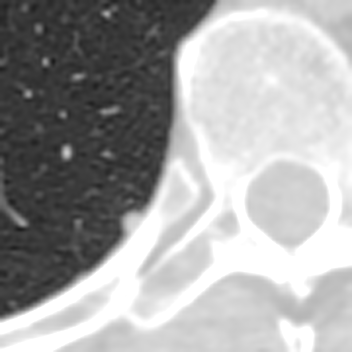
Chest CT, targeted axial slice, lung window (level -450, width 1500 HU).
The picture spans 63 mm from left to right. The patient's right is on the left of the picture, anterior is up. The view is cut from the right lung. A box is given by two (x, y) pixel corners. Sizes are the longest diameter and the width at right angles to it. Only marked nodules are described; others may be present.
- Findings: Lung nodule in the right lung, about 5 by 3 mm.
- Position: Its bounding box is (121, 211)-(140, 234).
- Impression: 5 mm lung nodule in the right lung.